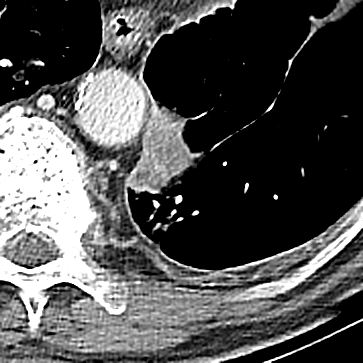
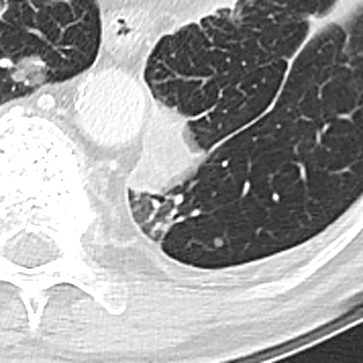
Thoracic CT, axial image, magnified, mediastinal window, then lung window.
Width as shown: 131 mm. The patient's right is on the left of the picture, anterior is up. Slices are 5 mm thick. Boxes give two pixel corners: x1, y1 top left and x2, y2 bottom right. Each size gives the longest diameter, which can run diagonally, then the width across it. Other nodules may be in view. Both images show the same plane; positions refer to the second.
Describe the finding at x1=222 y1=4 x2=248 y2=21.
Nodule, about 1.0 x 0.6 cm.
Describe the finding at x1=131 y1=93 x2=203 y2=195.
Solid mass, about 3.7 x 2.6 cm.